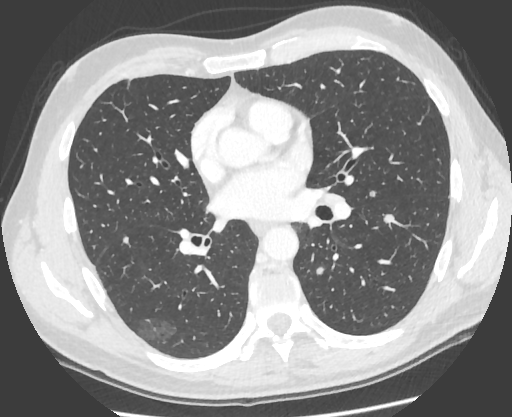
Chest CT with intravenous contrast, series of seven axial images, cranial to caudal, lung window (level -600, width 1600 HU).
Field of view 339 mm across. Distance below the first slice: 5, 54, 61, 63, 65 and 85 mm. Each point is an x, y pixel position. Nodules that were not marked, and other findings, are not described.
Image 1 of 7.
This slice shows three pulmonary nodules. (1) 0.6 x 0.5 cm nodule in the right mid zone, surrounded by aerated lung, at (126, 240). (2) 0.5 x 0.4 cm nodule in the mid zone of the left lung, posteriorly, surrounded by aerated lung, at (320, 272). (3) 0.7 x 0.7 cm nodule in the left mid lung, away from the chest wall, at (389, 218).
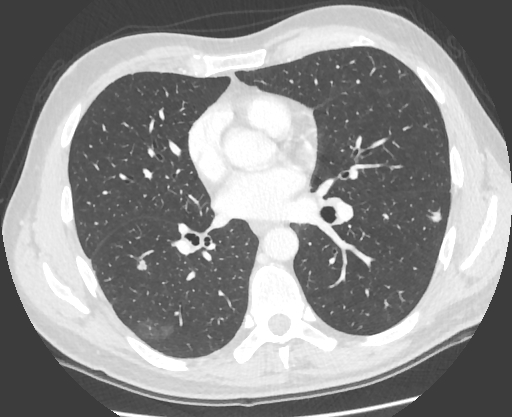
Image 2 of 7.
There are two pulmonary nodules on this slice. (1) 0.8 x 0.6 cm nodule in the right mid zone, surrounded by aerated lung, at (141, 267). (2) 0.8 x 0.8 cm nodule in the mid zone of the left lung, close to the pleura, at (437, 216).
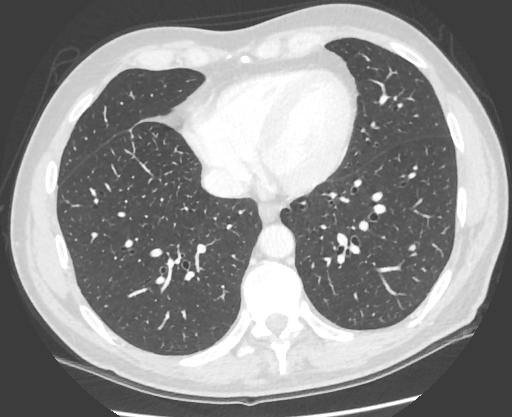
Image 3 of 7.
Nodule in the left lower zone, away from the chest wall, about 0.5 x 0.4 cm. Position: (413, 248).
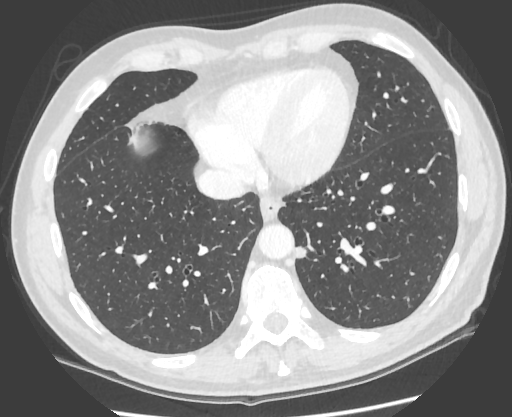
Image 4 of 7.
There is a nodule in the left lower lung, posteriorly, measuring about 1.0 x 0.8 cm. Position: (300, 252).
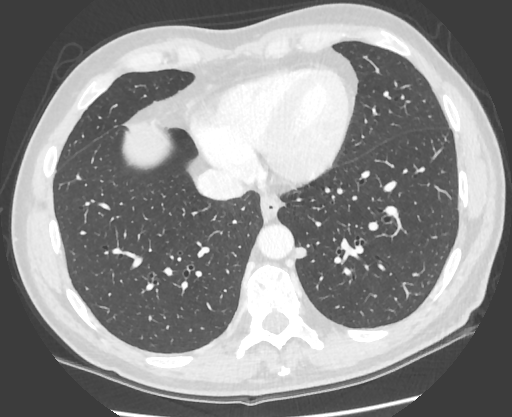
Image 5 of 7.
There is a round nodule in the left lower zone, posteriorly, measuring about 1.0 x 0.9 cm. Position: (300, 253).
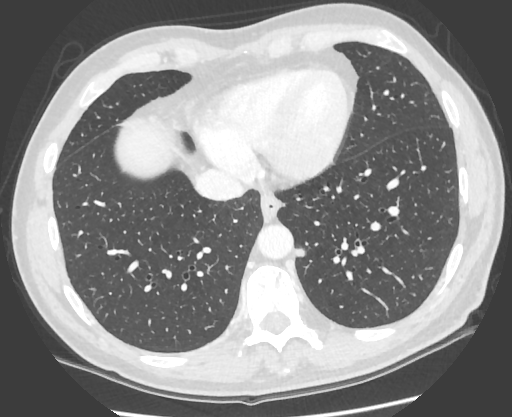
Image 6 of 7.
There is a nodule in the left lower lung, posteriorly, measuring about 0.6 x 0.5 cm. It is larger on the slices above. It lies at (301, 252).
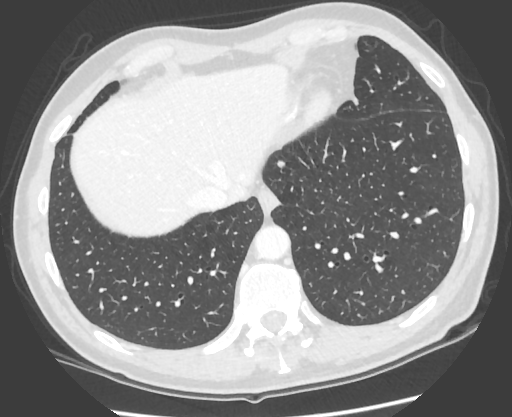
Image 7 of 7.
There is a nodule in the left lower lung, measuring about 0.5 x 0.5 cm. It lies at (280, 165).
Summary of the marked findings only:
These slices show multiple nodules in both lungs.